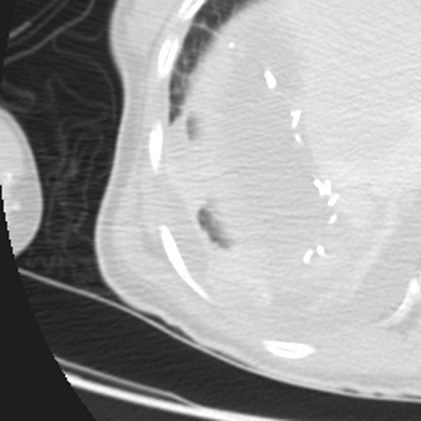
Thoracic CT, magnified transverse slice, lung window settings.
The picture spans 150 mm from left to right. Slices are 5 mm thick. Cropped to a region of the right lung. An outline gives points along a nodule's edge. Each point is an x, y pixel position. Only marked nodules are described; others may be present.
This slice shows an elongated, band-like lesion of about 40 x 13 mm in the right lung. Its edge follows 181,108 163,130 163,145 174,187 185,209 195,218 204,205 204,189 199,163 193,149 190,120 186,110.